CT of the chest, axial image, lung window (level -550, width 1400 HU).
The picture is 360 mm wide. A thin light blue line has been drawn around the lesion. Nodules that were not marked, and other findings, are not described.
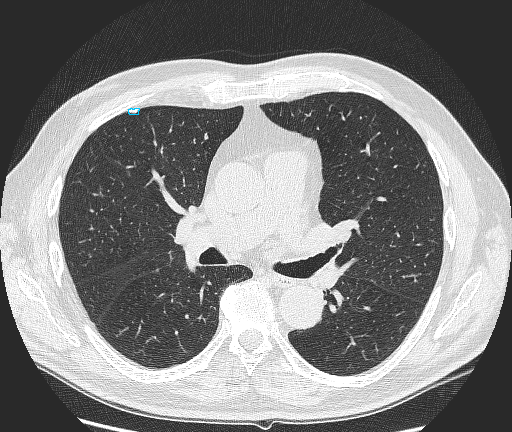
{"findings": "There is a densely calcified nodule in the right mid lung, anterior, measuring about 0.6 x 0.4 cm."}